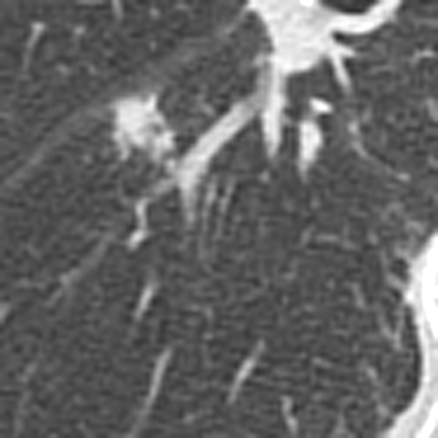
CT of the chest, series of four magnified axial images, cranial to caudal, lung window.
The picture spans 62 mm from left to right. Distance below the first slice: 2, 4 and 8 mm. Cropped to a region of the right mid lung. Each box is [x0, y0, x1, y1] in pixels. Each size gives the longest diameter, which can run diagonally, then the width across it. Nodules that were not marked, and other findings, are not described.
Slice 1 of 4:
A solid pulmonary nodule is seen in the mid zone of the right lung, surrounded by aerated lung; it measures about 13 x 9 mm on this slice. It lies within [113, 94, 178, 173].
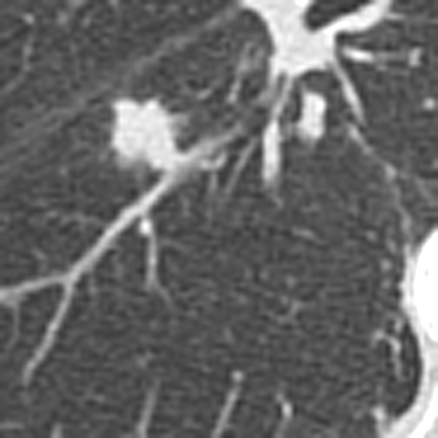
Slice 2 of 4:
There is a solid pulmonary nodule in the right mid lung, away from the chest wall, measuring about 13 x 12 mm. It is dense throughout, with no ground-glass part. Its bounding box is [108, 94, 187, 173].
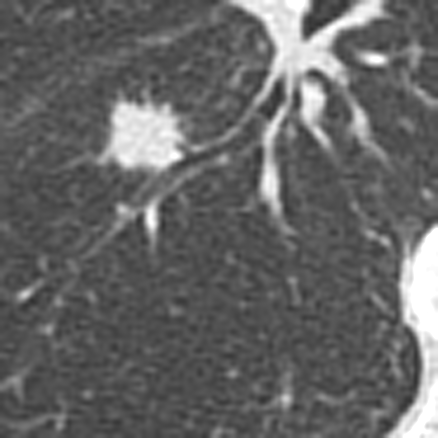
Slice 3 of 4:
There is a solid pulmonary nodule in the right mid lung, surrounded by aerated lung, measuring about 12 x 11 mm. Location on the image: [108, 104, 183, 173].
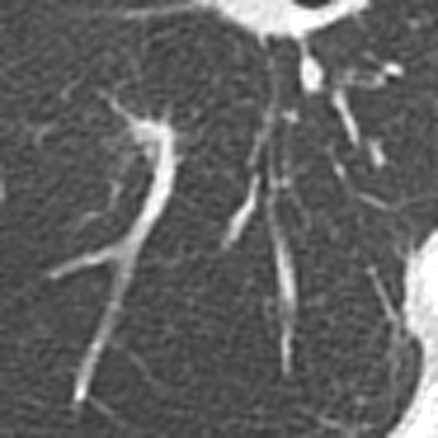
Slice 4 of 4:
There is a solid pulmonary nodule in the mid zone of the right lung, measuring about 6 mm. Position: [137, 122, 173, 162].
Summary: Solid pulmonary nodule in the right mid zone, up to 13 mm on these images.